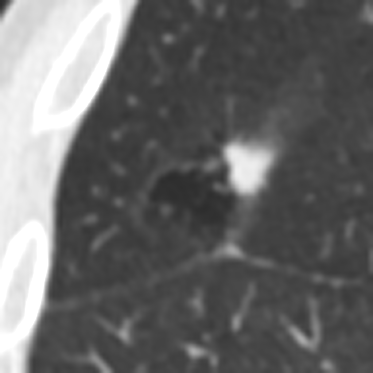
Thoracic CT, magnified axial slice, lung window settings.
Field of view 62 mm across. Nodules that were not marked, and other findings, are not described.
- Findings: This slice shows a rounded solid nodule of about 11 by 10 mm in the lung, surrounded by aerated lung.
- Impression: Solid nodule in the lung, 11 mm.